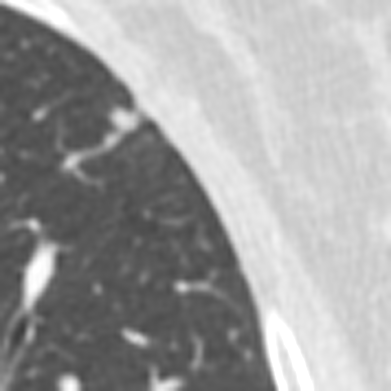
Thoracic CT, transverse slice, magnified, lung window settings.
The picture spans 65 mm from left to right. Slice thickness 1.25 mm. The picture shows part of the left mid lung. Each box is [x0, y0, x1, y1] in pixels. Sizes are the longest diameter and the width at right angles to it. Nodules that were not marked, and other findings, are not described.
Solid nodule in the left mid zone, about 6 mm. Position: [110, 105, 140, 135].